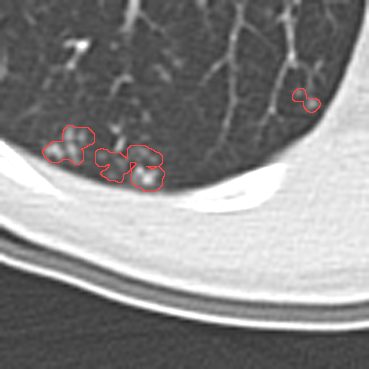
CT of the chest, enlarged transverse slice, lung window settings.
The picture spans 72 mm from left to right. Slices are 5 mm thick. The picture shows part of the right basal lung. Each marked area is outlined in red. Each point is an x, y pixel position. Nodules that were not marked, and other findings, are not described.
- Findings: At least three nodules are seen on this slice. (1) Cluster of touching nodules or irregular nodule, 10 by 7 mm, in the right lung, in contact with the chest wall pleura, at (74, 139). (2) 14 by 9 mm cluster of touching nodules or irregular nodule in the basal zone of the right lung, in contact with the chest wall pleura, at (150, 180). (3) 3 mm cluster of touching nodules or irregular nodule in the right lung, at (311, 105).
- Impression: Multiple pulmonary nodules, up to 14 mm here.